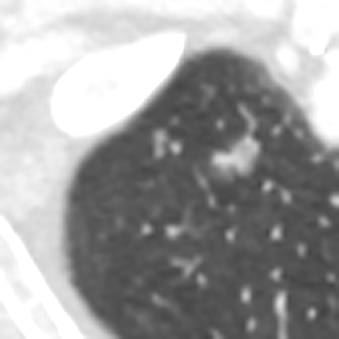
CT of the lungs, series of six magnified axial images, cranial to caudal, lung window (level -550, width 1400 HU).
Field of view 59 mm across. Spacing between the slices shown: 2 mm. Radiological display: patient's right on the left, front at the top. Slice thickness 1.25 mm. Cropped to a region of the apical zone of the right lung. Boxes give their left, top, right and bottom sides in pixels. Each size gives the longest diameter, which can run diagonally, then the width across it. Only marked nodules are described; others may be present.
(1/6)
There is a solid lung nodule in the apical zone of the right lung, measuring about 6 x 4 mm. This slice passes near its upper edge. It lies within left=234, top=142, right=257, bottom=176.
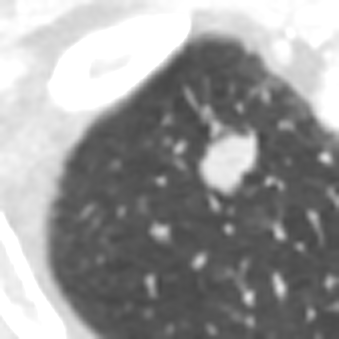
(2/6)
There is a solid lung nodule in the apical zone of the right lung, measuring about 12 x 9 mm. Position: left=202, top=137, right=261, bottom=189.
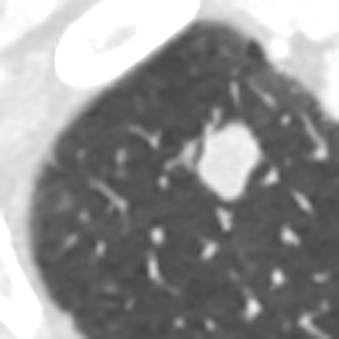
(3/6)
This slice shows a solid lung nodule of about 14 x 11 mm in the right apical zone, surrounded by aerated lung. It is of uniform soft-tissue density and hides the vessels within it. It lies within left=198, top=125, right=261, bottom=201.
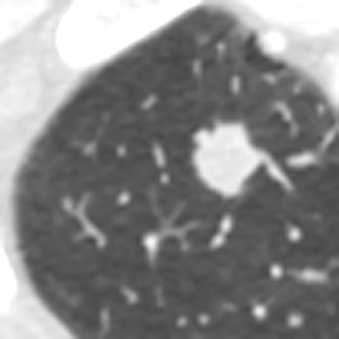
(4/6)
This slice shows a solid lung nodule of about 14 x 12 mm in the apical zone of the right lung, away from the chest wall. Location on the image: left=194, top=125, right=265, bottom=201.
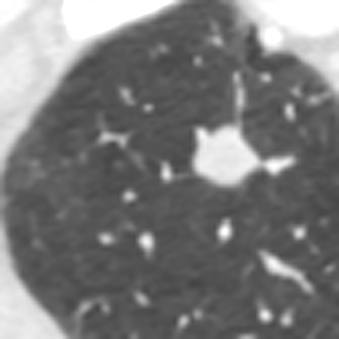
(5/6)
Solid lung nodule in the right apical zone, surrounded by aerated lung, about 12 x 11 mm. Position: left=198, top=125, right=261, bottom=185.
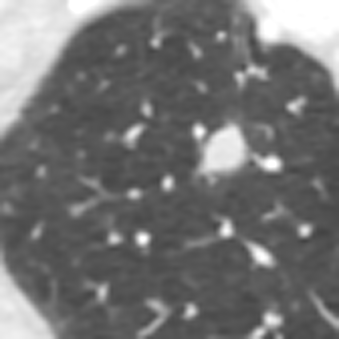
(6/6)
This slice shows a solid lung nodule of about 9 x 7 mm in the right apical lung. This slice passes near its lower edge. Location on the image: left=206, top=129, right=249, bottom=173.
Conclusion: Solid lung nodule in the apical zone of the right lung. It has a volume of about 880 mm³ and a craniocaudal extent of 12 mm.